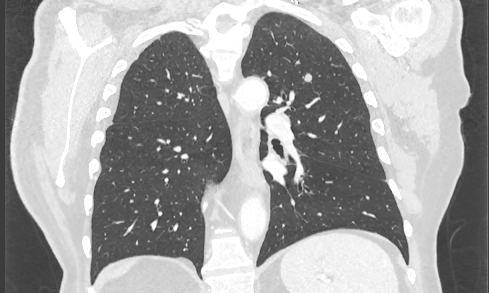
CT of the lungs, coronal reconstruction, lung window (level -600, width 1600 HU).
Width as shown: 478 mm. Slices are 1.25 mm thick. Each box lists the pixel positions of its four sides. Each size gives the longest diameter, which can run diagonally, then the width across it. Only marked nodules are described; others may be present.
Findings: Round solid lung nodule in the left upper lobe, about 0.9 x 0.8 cm. It is of uniform soft-tissue density and hides the vessels within it. Position: left=305, top=73, right=312, bottom=81.
Impression: Solid lung nodule in the left upper lobe, 0.8 cm in average diameter.